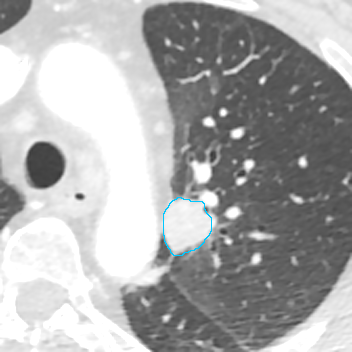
CT of the lungs, magnified axial slice, lung window settings.
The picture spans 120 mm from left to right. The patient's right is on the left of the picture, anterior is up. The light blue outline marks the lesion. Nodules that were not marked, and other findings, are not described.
{"findings": "A solid nodule is seen in the lung, abutting the mediastinal or hilar structures; it measures about 1.9 x 1.6 cm on this slice."}